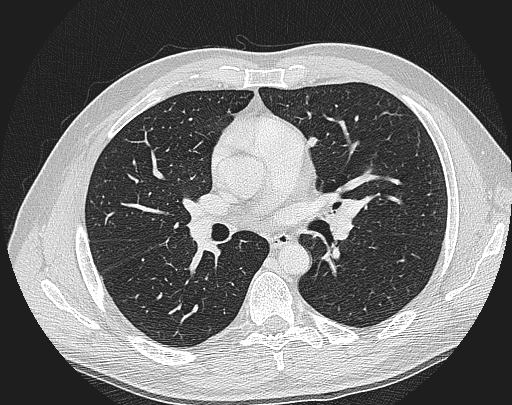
Chest CT, an overview slice, then enlarged views.
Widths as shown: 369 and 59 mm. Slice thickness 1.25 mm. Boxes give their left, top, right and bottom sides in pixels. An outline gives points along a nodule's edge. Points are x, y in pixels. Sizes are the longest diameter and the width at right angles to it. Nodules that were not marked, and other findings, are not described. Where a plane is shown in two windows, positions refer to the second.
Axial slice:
A solid lung nodule is seen in the left mid zone, anterior, abutting the mediastinal or hilar structures; it measures about 7 mm on this slice. Its bounding box is left=308, top=137, right=317, bottom=146.
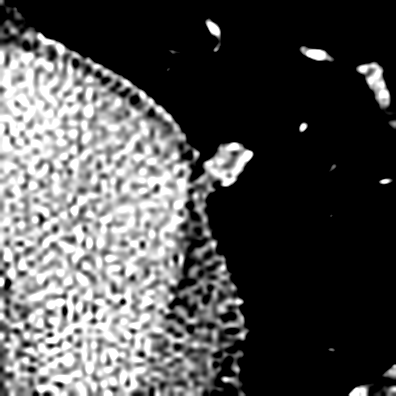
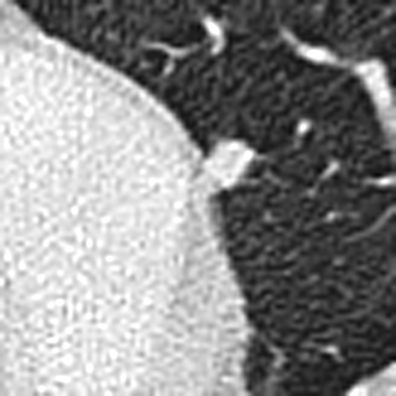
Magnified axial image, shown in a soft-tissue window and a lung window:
There is a solid lung nodule in the mid zone of the left lung, abutting the mediastinal or hilar structures, measuring about 7 mm. Its edge follows (230, 140) (209, 160) (208, 171) (238, 187) (253, 150) (242, 140).
IMPRESSION: Solid lung nodule in the left mid lung, up to 7 mm on these images.